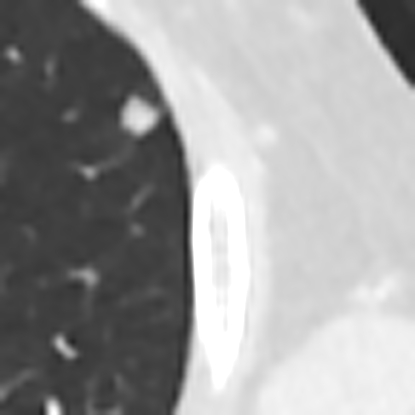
CT of the chest, magnified transverse slice, lung window.
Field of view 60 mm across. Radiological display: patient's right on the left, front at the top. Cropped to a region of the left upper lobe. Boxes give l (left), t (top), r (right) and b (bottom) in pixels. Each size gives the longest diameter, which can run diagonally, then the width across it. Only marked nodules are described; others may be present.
Description: A solid pulmonary nodule is seen in the left upper lobe, in contact with the chest wall pleura; it measures about 0.6 x 0.6 cm on this slice. It lies within l=121, t=98, r=160, b=137.